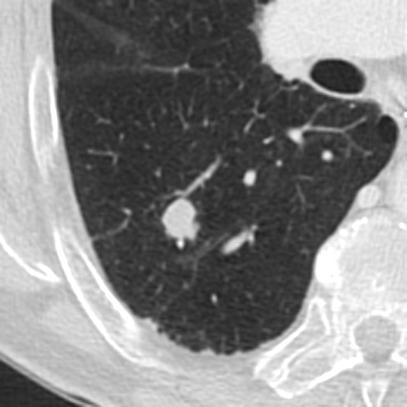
Chest CT, six enlarged axial slices from top to bottom, lung window settings.
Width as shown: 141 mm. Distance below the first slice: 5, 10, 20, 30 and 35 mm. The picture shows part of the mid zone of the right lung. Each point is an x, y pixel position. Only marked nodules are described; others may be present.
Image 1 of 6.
Solid lung mass in the right mid lung, about 1.6 x 1.3 cm. It is larger on the slices below.
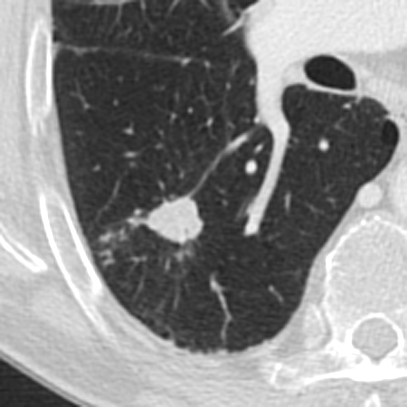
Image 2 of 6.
Solid lung mass in the right mid zone, about 2.4 x 1.6 cm. It is larger on the slices below.
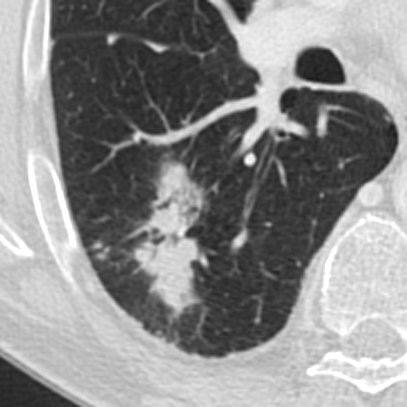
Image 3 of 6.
There are two pulmonary lesions on this slice. (1) Nodule, 0.6 x 0.4 cm, in the right lung, surrounded by aerated lung, at (110, 39). (2) Solid lung mass, 5.5 x 2.7 cm, in the mid zone of the right lung, at (171, 247).
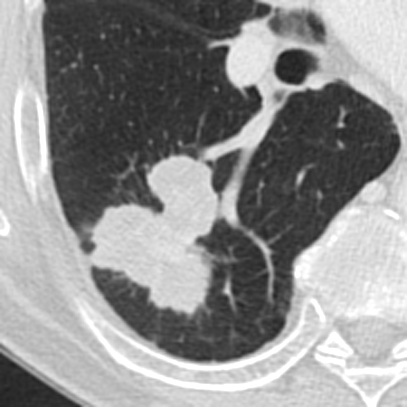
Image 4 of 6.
Solid lung mass in the right mid zone, peripheral, about 5.7 x 4.6 cm.
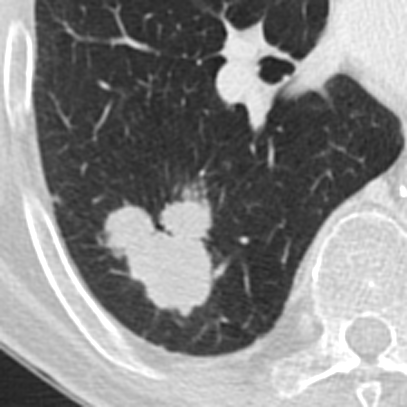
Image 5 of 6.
There is a solid lung mass in the mid zone of the right lung, subpleural, measuring about 4.9 x 4.2 cm.
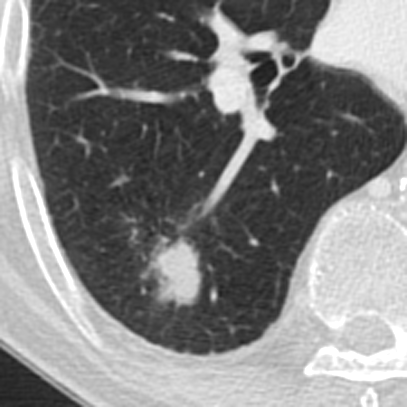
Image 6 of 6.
Solid lung mass in the right mid zone, about 2.6 x 2.4 cm. This slice passes near its lower edge.
IMPRESSION: Two lesions are seen on these slices in the right lung.